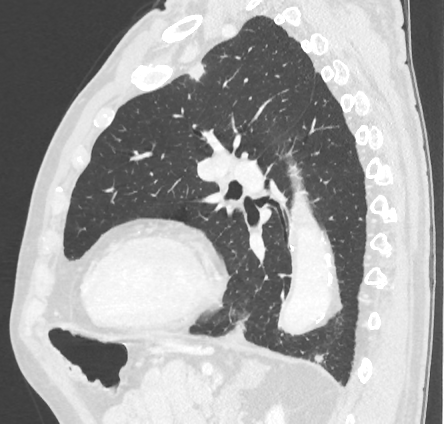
CT of the chest, contrast-enhanced, sagittal reconstruction, lung window settings.
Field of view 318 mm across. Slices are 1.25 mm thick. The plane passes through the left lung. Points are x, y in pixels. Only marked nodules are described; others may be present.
This plane shows two pulmonary nodules. (1) 1.4 x 1.0 cm solid nodule in the left upper lobe, anterior, at (197, 72). (2) Solid nodule, 0.6 x 0.5 cm, in the left lower lobe, posterior, at (319, 357).